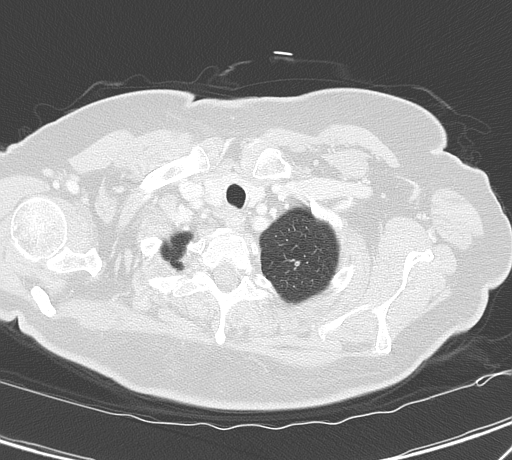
CT of the chest with intravenous contrast, series of six axial images, cranial to caudal, lung window (level -600, width 1600 HU).
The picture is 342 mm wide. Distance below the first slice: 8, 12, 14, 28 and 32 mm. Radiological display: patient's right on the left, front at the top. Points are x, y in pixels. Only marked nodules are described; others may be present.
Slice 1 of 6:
Nodule in the left apical zone, away from the chest wall, about 5 mm. Position: (298, 263).
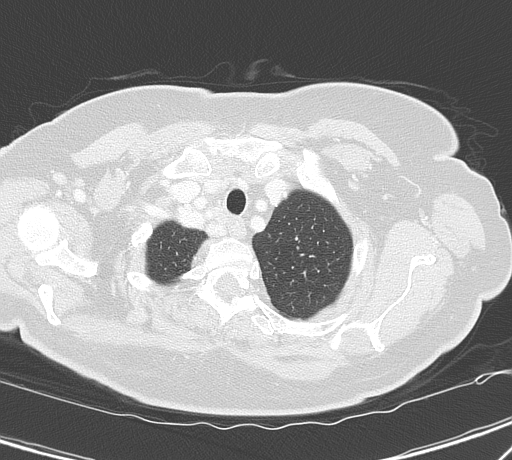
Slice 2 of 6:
There is a nodule in the apical zone of the left lung, surrounded by aerated lung, measuring about 4 mm. Location on the image: (298, 247).
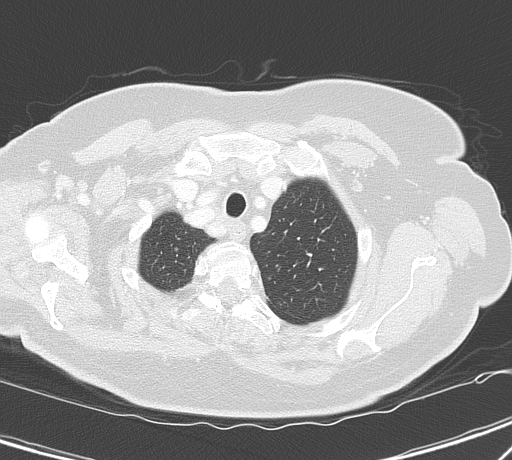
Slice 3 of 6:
This slice shows a nodule of about 3 mm in the right apical zone. Position: (176, 249).
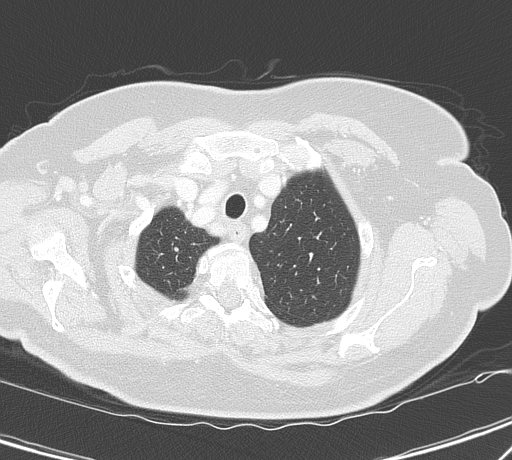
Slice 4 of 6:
A nodule is seen in the right apical zone, away from the chest wall; it measures about 4 mm on this slice. Position: (176, 249).
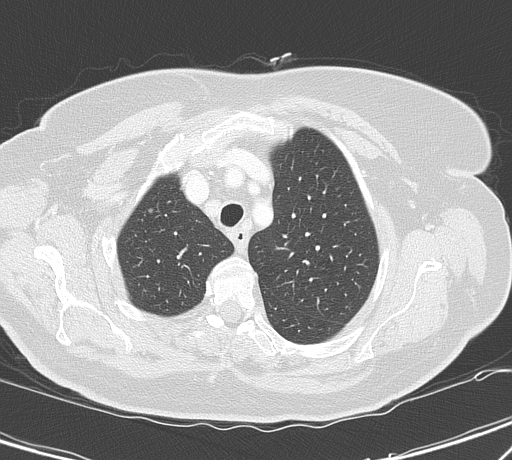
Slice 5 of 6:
Nodule in the right apical lung, anteriorly, about 4 mm. This slice passes near its lower edge. Location on the image: (151, 210).
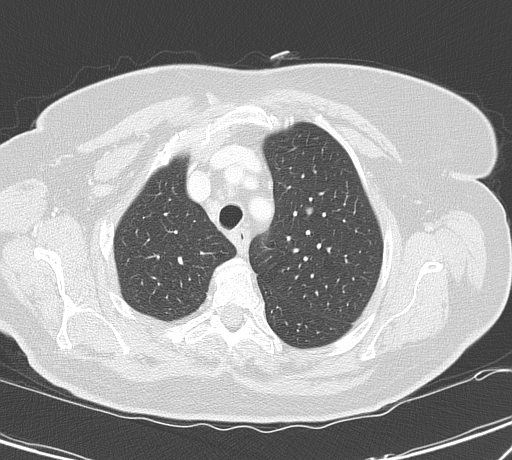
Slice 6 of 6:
A nodule is seen in the upper zone of the left lung; it measures about 6 mm on this slice. It lies at (310, 211).
IMPRESSION: These slices show multiple nodules in both lungs.